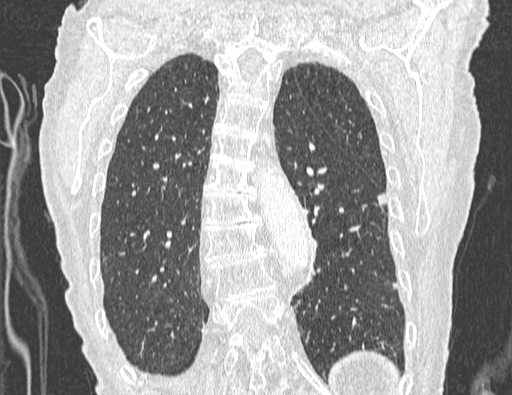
Thoracic CT with intravenous contrast, coronal reformat, lung window (level -600, width 1600 HU).
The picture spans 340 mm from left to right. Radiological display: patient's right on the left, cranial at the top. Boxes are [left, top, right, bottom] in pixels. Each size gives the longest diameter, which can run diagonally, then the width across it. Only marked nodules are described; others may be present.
On this image: This plane shows a solid nodule of about 0.9 x 0.6 cm in the mid zone of the left lung. Its bounding box is [377, 193, 387, 204].
Conclusion: 0.9 cm solid nodule in the mid zone of the left lung.